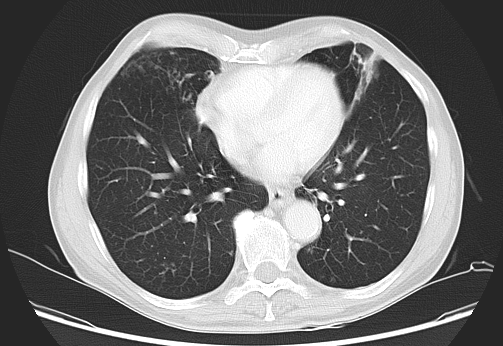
CT of the lungs, whole-chest slice followed by magnified views.
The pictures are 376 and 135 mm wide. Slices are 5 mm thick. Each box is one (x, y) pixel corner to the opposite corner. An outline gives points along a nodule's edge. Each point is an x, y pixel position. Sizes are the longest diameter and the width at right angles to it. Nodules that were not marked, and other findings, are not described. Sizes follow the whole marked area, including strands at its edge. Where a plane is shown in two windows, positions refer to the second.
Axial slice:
This slice shows at least eight nodules. (1) Lung nodule, 4 mm, in the right lower lung, anteriorly, at (156, 67). (2) Lung nodule, 5 mm, in the right lung, anterior, at (172, 53). (3) 6 by 3 mm lesion in the right lung, anteriorly, within (186, 74) to (194, 77). (4) Lung nodule, 5 by 3 mm, in the right lower zone, anterior, at (190, 95). (5) 6 mm cluster of touching nodules or irregular nodule, anteriorly, within (206, 71) to (214, 78). (6) Lung nodule, 4 by 2 mm, in the lower zone of the right lung, posteriorly, at (231, 253). (7) Lung nodule, 12 by 6 mm, in the left lower zone, anteriorly, surrounded by aerated lung, within (355, 85) to (364, 100). (8) 25 by 14 mm irregular nodule or cluster of touching nodules in the left lung, anterior, abutting the pleura, within (363, 52) to (382, 85).
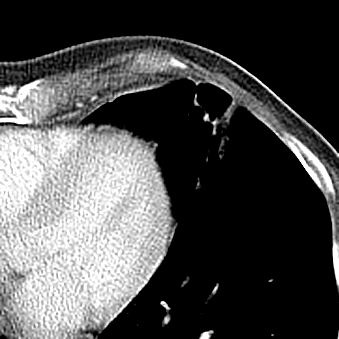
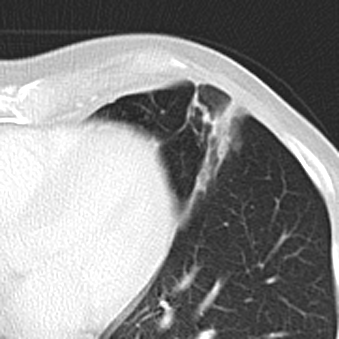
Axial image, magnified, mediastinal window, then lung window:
This slice shows two pulmonary nodules. (1) Lung nodule, 12 by 6 mm, in the left lung, away from the chest wall, outline 208,163 204,164 197,180 203,192 207,191 214,167. (2) 25 by 14 mm lesion in the left lung, against the costal pleura, within (212, 101) to (247, 161).
Impression: Multiple pulmonary nodules in both lungs.